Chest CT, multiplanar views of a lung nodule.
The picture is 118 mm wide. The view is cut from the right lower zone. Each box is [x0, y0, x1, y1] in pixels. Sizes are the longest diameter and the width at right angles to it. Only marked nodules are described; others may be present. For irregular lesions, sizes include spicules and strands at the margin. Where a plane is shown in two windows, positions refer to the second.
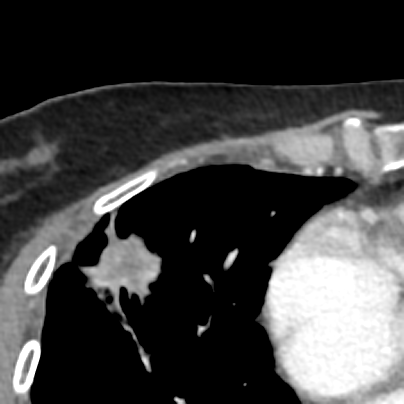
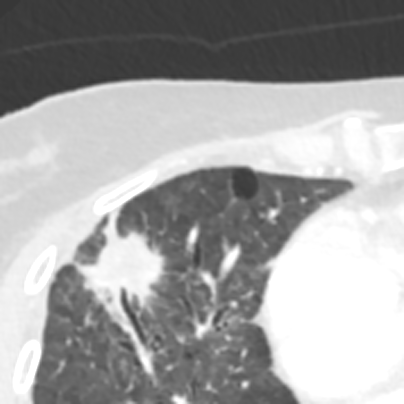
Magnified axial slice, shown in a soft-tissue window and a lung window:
There is an irregularly shaped solid lung nodule in the right lower lung, measuring about 29 x 24 mm. It is of uniform soft-tissue density and hides the vessels within it. On the soft-tissue window it remains visible, about 80 HU. It lies within [80, 213, 160, 312].
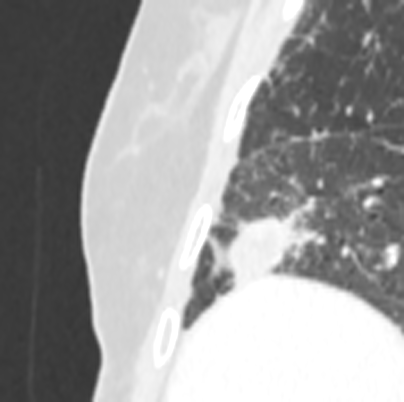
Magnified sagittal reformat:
This plane shows a solid lung nodule of about 26 x 16 mm in the right lower lung. Location on the image: [227, 218, 309, 277].
Conclusion: Solid lung nodule in the right lower lung. It is 29 x 24 mm at its widest and spans 19 mm craniocaudally.